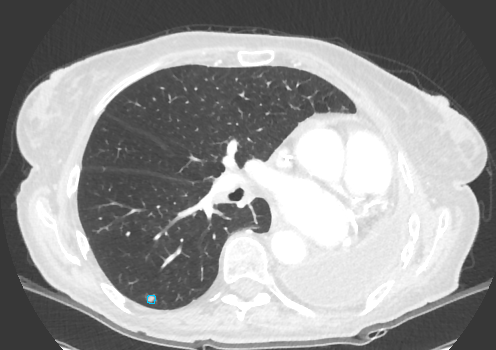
CT of the lungs with intravenous contrast, axial image, lung window.
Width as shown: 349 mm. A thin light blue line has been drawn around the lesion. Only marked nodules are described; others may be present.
Description: Solid lung nodule in the right lung, posterior, close to the pleura, about 0.5 x 0.5 cm.